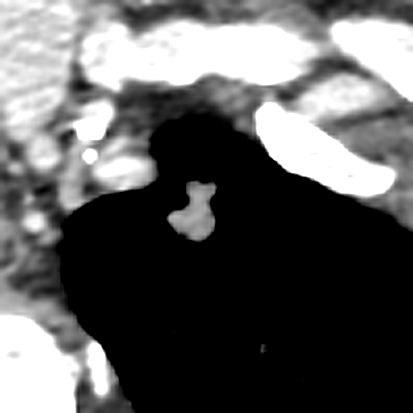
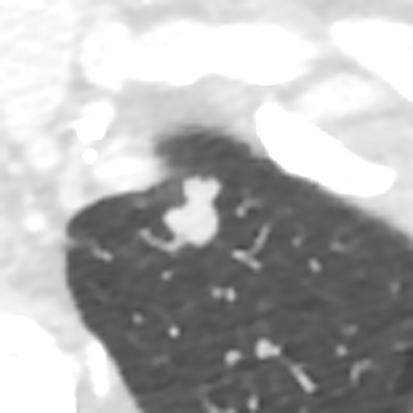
Chest CT, axial slice, magnified, mediastinal window, then lung window.
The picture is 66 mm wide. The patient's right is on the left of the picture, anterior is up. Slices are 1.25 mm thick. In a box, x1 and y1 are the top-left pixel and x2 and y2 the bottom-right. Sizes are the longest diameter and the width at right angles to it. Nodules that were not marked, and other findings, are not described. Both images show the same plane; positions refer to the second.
Findings: Solid nodule in the lung, subpleural, about 10 x 9 mm. It lies about 8 mm from the chest wall pleura. Location on the image: x1=171 y1=184 x2=220 y2=245.
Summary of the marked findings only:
10 mm solid nodule in the lung.